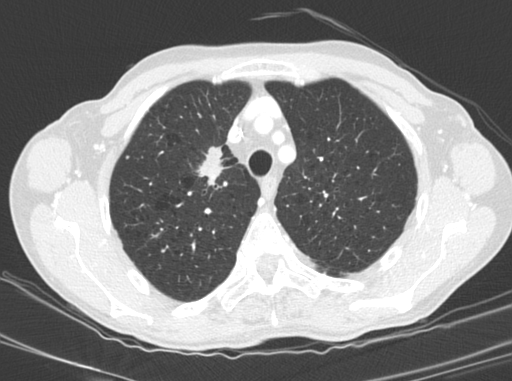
Thoracic CT with intravenous contrast, an overview slice, then enlarged views.
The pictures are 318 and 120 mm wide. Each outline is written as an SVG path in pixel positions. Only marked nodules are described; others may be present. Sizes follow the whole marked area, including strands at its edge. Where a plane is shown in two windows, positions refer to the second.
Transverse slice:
This slice shows an irregularly shaped solid nodule of about 23 by 14 mm in the right upper lobe. Outline: M213 147L210 148L207 160L200 169L201 175L206 174L210 177V184H213L214 178L222 168L217 164L221 153L219 149Z.
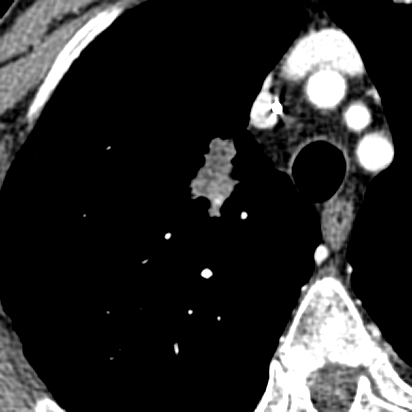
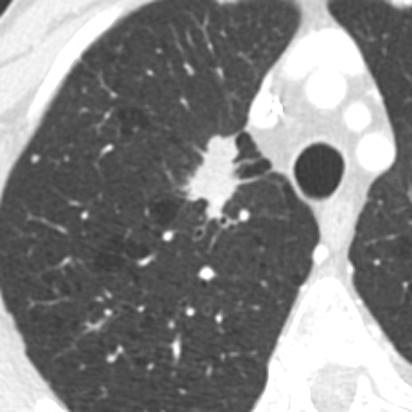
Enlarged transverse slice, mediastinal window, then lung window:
It measures about 23 by 14 mm on this slice. On the soft-tissue window it remains visible, about 30 HU. Its edge follows M218 137L211 140L205 165L190 184L193 197L202 195L211 201V216L219 215L222 202L237 182L228 174L232 168L230 160L236 150L231 141Z.
Conclusion: Solid nodule in the right upper lobe, up to 23 mm on these images.